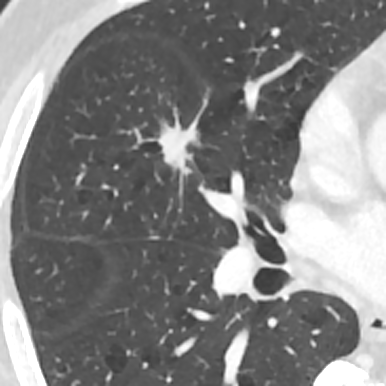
CT of the chest, six magnified axial slices from top to bottom, lung window.
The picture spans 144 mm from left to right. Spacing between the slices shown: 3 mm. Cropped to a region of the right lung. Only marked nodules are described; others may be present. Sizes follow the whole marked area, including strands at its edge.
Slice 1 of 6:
A solid mass is seen in the right lung; it measures about 2.2 x 1.6 cm on this slice. This slice passes near its upper edge.
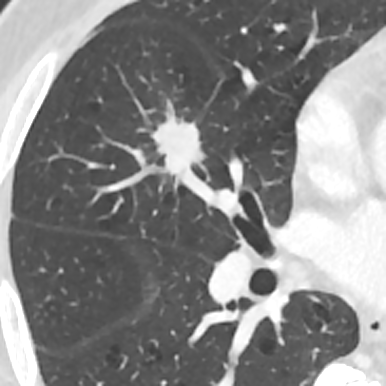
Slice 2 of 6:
The mass measures about 2.6 x 1.9 cm here.
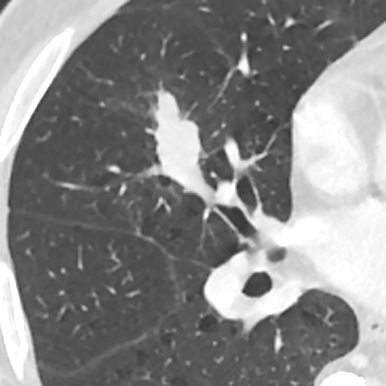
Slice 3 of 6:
It measures about 3.7 x 1.8 cm on this slice. It is of uniform soft-tissue density and hides the vessels within it.
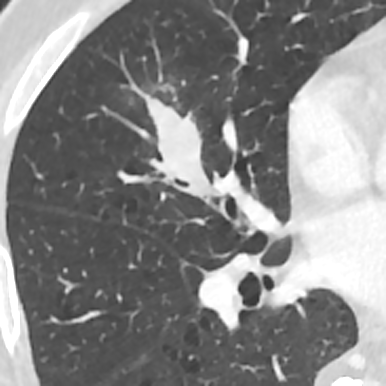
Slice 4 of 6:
It measures about 4.7 x 2.3 cm on this slice.
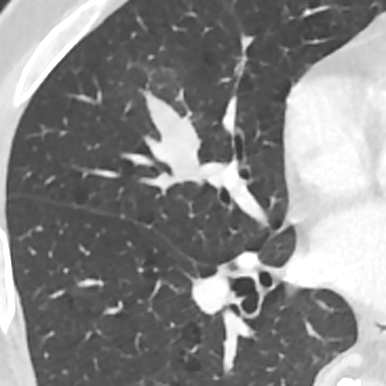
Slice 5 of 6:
About 4.1 x 1.8 cm here.
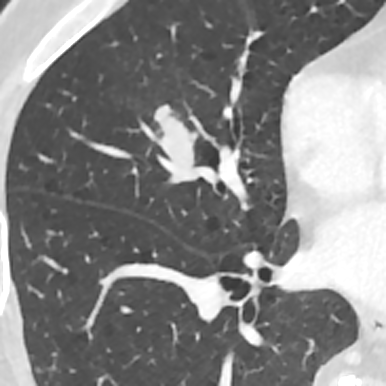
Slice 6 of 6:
It measures about 2.5 x 1.1 cm on this slice. It is larger on the slices above.
IMPRESSION: Solid mass in the right lung. It measures 4.7 x 2.3 cm on its widest slice and 21 mm from top to bottom, volume about 6.5 mL.